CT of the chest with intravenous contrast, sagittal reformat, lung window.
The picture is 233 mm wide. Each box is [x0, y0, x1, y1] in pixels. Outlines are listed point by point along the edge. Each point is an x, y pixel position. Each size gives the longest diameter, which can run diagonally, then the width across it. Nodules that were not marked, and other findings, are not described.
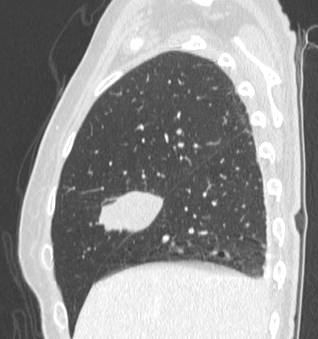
{"findings": "There are two pulmonary lesions on this plane. (1) 5.3 x 3.0 cm solid mass, outline 164,198 144,191 129,191 121,198 116,198 114,202 102,206 100,220 97,223 103,223 108,229 127,227 136,230 147,227 164,204. (2) 0.5 x 0.5 cm nodule in the upper lung, within [176, 128, 182, 134].", "impression": "Multiple pulmonary lesions, up to 5.3 cm here."}